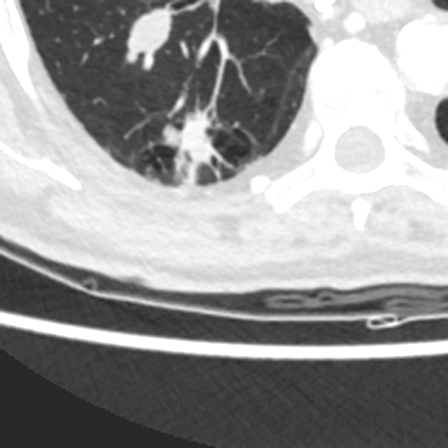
Thoracic CT, series of four magnified axial images, cranial to caudal, lung window.
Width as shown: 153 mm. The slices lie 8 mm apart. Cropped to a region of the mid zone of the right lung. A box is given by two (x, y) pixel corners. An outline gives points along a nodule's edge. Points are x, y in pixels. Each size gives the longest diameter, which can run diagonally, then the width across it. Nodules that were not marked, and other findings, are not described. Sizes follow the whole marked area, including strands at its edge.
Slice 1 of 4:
This slice shows two pulmonary nodules. (1) 22 by 14 mm solid nodule in the right lung, surrounded by aerated lung, within (127, 10)-(172, 71). (2) Solid nodule, 27 by 20 mm, in the right mid lung, within (163, 111)-(216, 186).
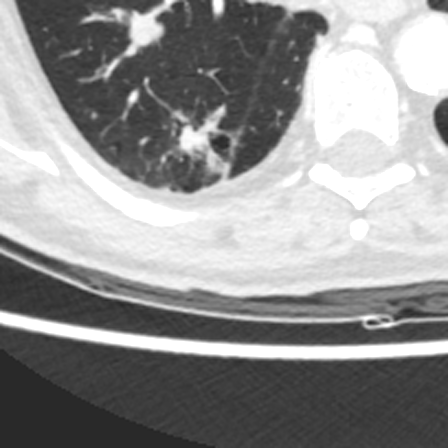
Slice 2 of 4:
At least two nodules are seen on this slice. (1) 29 by 17 mm cluster of touching nodules or irregular nodule in the right lung, away from the chest wall, outline (166, 8) (156, 7) (148, 13) (113, 9) (111, 18) (96, 13) (83, 23) (115, 21) (125, 25) (130, 31) (130, 43) (123, 55) (134, 56) (141, 47) (164, 35) (156, 19). (2) Irregular nodule or cluster of touching nodules, 28 by 21 mm, in the mid zone of the right lung, within (172, 106)-(238, 175).
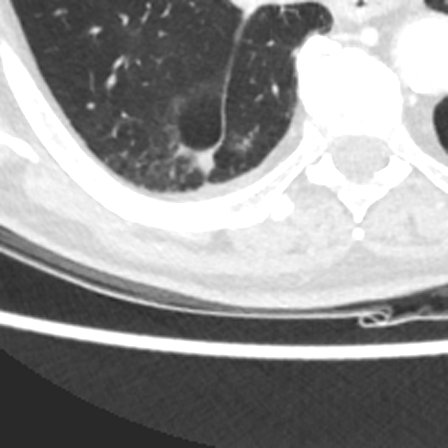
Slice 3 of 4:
This slice shows at least two nodules. (1) 15 by 13 mm cluster of touching nodules or irregular nodule in the right mid zone, within (174, 145)-(214, 177). (2) 6 mm nodule in the right lung, close to the pleura, within (237, 138)-(252, 153).
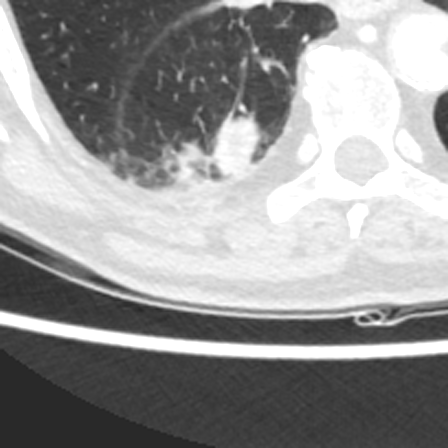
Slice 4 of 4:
A group of merging nodules or irregular mass is seen in the mid zone of the right lung; it measures about 38 by 19 mm on this slice. It is larger on the slices below. It lies within (160, 113)-(263, 186).
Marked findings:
These slices show multiple lesions in the right lung.